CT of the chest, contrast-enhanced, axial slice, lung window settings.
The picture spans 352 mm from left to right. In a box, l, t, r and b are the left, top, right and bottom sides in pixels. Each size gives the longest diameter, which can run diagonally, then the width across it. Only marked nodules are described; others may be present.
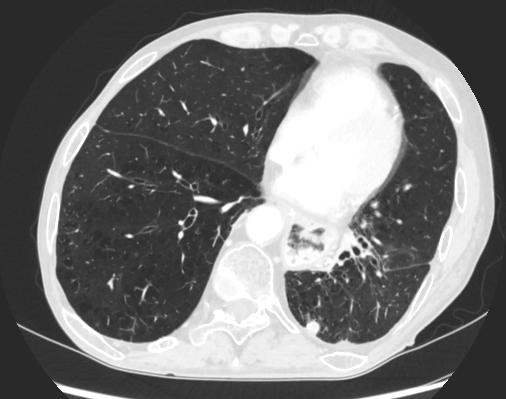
Solid nodule in the left lung, posterior, about 1.1 x 0.9 cm. Location on the image: l=307, t=320, r=319, b=335.